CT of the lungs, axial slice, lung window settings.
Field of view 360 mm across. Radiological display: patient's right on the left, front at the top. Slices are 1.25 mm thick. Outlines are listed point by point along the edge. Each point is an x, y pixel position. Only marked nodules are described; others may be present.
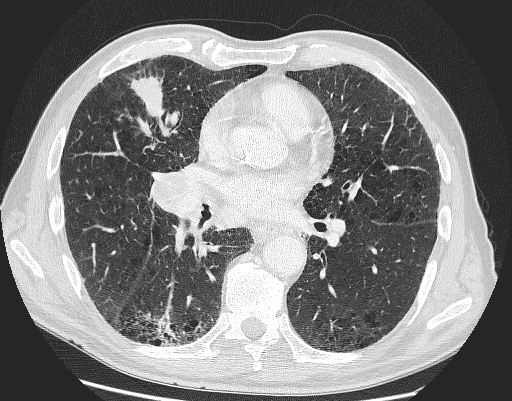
On this image: This slice shows a solid mass of about 32 by 20 mm in the right lung, anteriorly, close to the pleura. It is dense throughout, with no ground-glass part. Its edge follows 134,79 130,88 144,103 148,114 151,116 160,116 164,111 164,109 161,106 162,86 160,81 154,76 145,77 141,79.
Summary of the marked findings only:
Right lung: solid mass, 32 mm.